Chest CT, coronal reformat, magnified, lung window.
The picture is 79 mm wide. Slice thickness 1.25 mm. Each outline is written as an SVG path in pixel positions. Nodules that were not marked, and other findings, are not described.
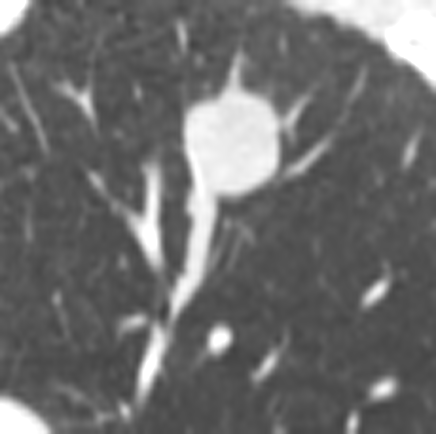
Rounded solid nodule in the lung, about 21 by 20 mm. It is of uniform soft-tissue density and hides the vessels within it. Its edge follows M194 104L183 128L191 171L206 191L257 192L278 177L279 120L262 90H226Z.